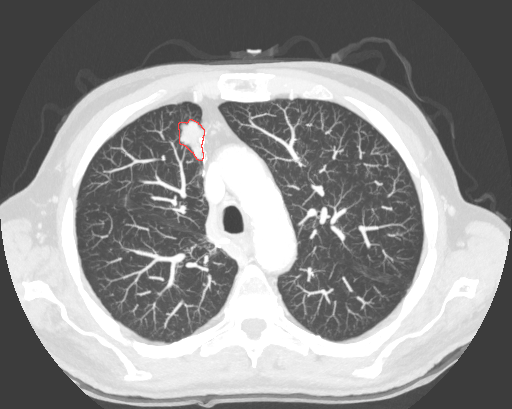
Chest CT, axial maximum intensity projection, 11 mm slab, lung window settings.
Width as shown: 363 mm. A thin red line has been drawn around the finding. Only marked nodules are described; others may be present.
There is a solid nodule in the upper zone of the right lung, anteriorly, measuring about 30 x 19 mm.